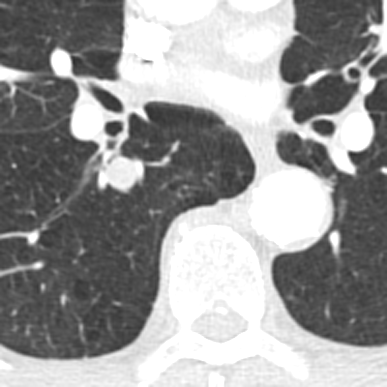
Thoracic CT, six enlarged axial slices from top to bottom, lung window settings.
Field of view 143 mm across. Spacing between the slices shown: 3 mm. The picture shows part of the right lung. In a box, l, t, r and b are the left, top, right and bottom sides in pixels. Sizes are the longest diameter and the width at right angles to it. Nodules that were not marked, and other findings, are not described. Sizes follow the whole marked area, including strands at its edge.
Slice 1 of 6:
This slice shows a solid nodule of about 1.2 x 1.2 cm in the right lung. This slice passes near its upper edge. It lies within l=106, t=158, r=138, b=189.
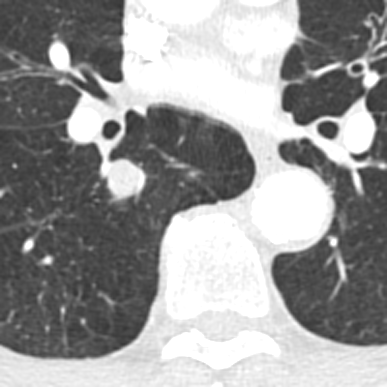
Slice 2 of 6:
Solid nodule in the right lung, about 1.4 x 1.2 cm. It is larger on the slices below. It lies within l=108, t=161, r=138, b=198.
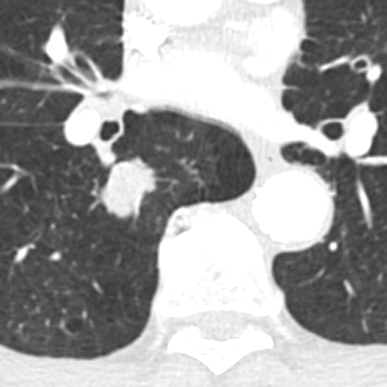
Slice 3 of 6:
There is a solid nodule in the right lung, measuring about 2.1 x 1.6 cm. It lies within l=104, t=160, r=152, b=214.
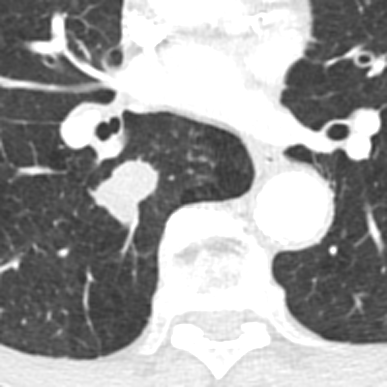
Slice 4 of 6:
A solid nodule is seen in the right lung; it measures about 2.5 x 2.2 cm on this slice. Position: l=93, t=161, r=158, b=223.
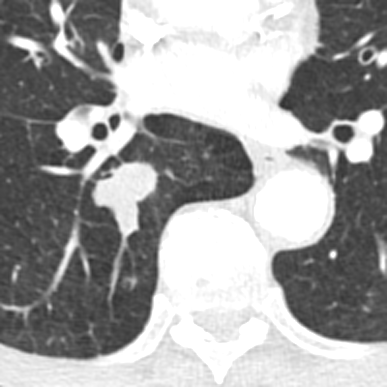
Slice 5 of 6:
This slice shows an irregularly shaped solid nodule of about 2.7 x 2.1 cm in the right lung. Position: l=95, t=163, r=154, b=235.
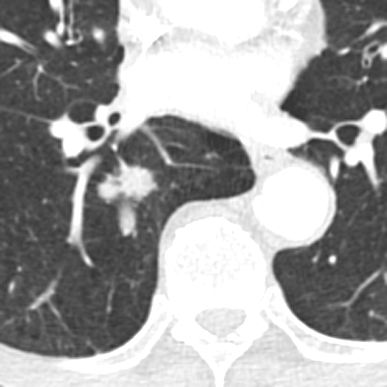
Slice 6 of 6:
An irregular solid nodule is seen in the right lung; it measures about 3.1 x 2.3 cm on this slice. Position: l=97, t=157, r=160, b=239.
Summary: Solid nodule in the right lung. It measures 3.1 x 2.3 cm on its widest slice and 20 mm from top to bottom, volume about 4.2 mL.